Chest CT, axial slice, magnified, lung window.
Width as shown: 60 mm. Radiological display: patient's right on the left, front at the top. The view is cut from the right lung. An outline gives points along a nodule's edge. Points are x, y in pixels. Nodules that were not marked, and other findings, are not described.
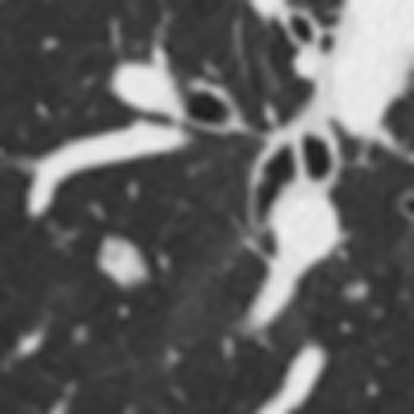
FINDINGS: This slice shows a solid nodule of about 7 by 5 mm in the right lung, surrounded by aerated lung. It is dense throughout, with no ground-glass part. Outline: (105, 254) (105, 268) (119, 283) (146, 278) (132, 249) (116, 243).